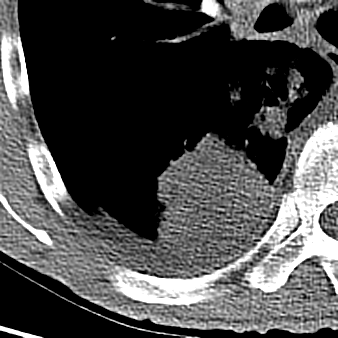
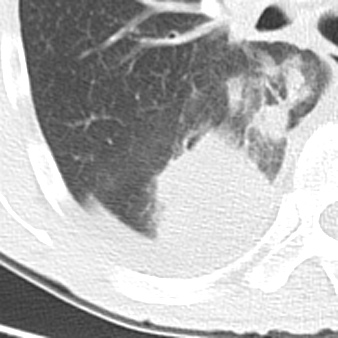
CT of the lungs, axial image, magnified, mediastinal window, then lung window.
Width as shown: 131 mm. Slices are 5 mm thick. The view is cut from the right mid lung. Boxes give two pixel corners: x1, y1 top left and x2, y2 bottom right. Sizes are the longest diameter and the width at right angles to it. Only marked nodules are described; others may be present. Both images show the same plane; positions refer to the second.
{"findings": "Solid mass in the right mid lung, about 5.6 x 4.5 cm.", "appearance": "On the soft-tissue window it remains visible, about 20 HU.", "position": "x1=154 y1=132 x2=272 y2=266.", "impression": "Solid mass in the right mid lung, 5.6 cm. A lung mass over 3 cm is treated as cancer until proven otherwise and usually needs PET/CT and tissue sampling."}